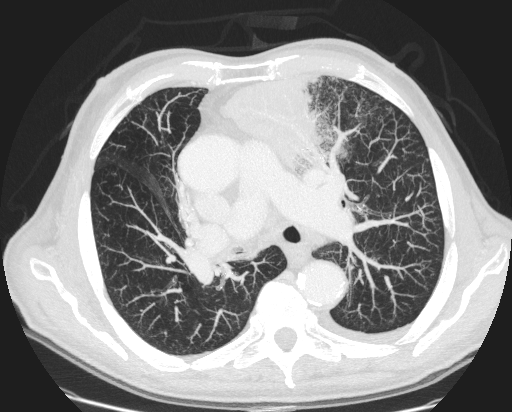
CT of the chest with intravenous contrast, 12 mm axial MIP, lung window.
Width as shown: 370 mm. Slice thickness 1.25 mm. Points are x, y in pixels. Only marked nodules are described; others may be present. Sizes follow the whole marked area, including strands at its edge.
An irregular solid lung mass is seen in the lung, anteriorly; it measures about 91 by 75 mm on this projection. Location on the image: (276, 115).